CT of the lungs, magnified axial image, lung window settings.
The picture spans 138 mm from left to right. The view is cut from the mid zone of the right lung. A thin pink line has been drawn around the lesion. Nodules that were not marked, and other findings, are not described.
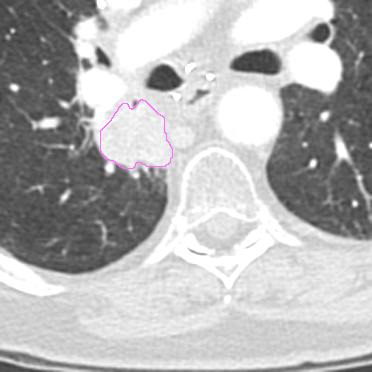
On this image: Solid lung mass in the right mid zone, abutting the mediastinal or hilar structures, about 27 x 25 mm. It is of uniform soft-tissue density and hides the vessels within it.